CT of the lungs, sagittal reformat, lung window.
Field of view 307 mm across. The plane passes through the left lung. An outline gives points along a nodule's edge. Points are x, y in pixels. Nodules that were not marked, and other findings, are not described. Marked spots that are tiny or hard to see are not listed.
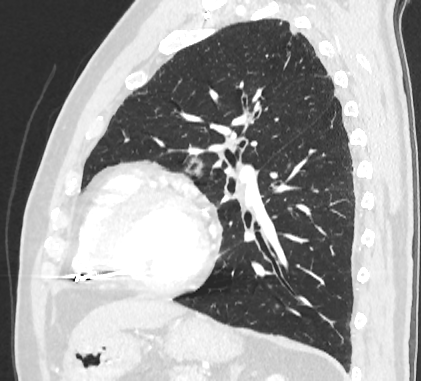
Description: This plane shows a subsolid nodule of about 15 x 14 mm in the mid zone of the left lung. Its edge follows 191,158 191,162 185,167 185,171 189,171 194,174 202,174 203,163 201,163 198,158.
Conclusion: Left mid lung: subsolid nodule, 15 mm.